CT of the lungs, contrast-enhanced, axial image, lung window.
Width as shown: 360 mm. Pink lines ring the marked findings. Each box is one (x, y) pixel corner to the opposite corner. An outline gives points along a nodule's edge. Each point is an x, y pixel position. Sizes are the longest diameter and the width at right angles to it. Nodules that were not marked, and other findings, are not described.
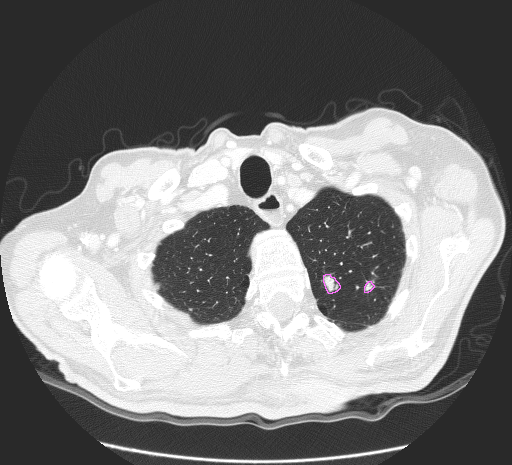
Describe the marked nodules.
Two nodules are seen on this slice. (1) Solid lung nodule, 13 x 10 mm, in the left lung, posteriorly, surrounded by aerated lung, outline 324,276 324,281 329,292 334,291 339,287 334,279 331,278 329,275. (2) Solid lung nodule, 7 x 5 mm, in the left lung, posteriorly, within (365, 282) to (373, 291).